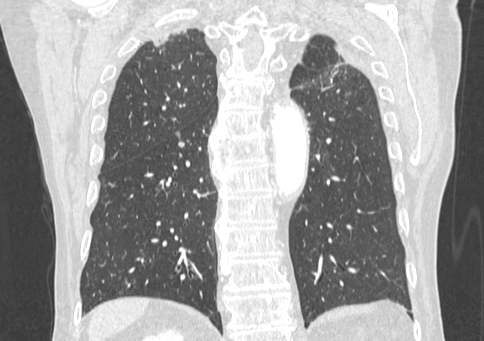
CT of the chest, contrast-enhanced, coronal reformatted image, lung window settings.
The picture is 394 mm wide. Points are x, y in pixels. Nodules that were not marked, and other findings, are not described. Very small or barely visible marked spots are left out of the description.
Findings: There is a pulmonary nodule in the right mid lung, measuring about 4 mm. Position: (181, 144).
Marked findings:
Pulmonary nodule in the right mid zone, 4 mm in average diameter.